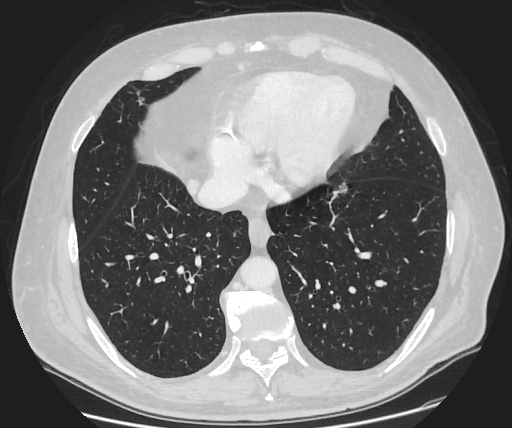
Chest CT, contrast-enhanced, axial image, lung window (level -450, width 1500 HU).
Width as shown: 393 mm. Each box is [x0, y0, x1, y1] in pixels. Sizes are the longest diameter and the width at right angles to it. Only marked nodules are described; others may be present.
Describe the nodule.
There is a solid lung nodule in the left lower zone, measuring about 8 mm.
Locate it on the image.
Its bounding box is [339, 183, 347, 193].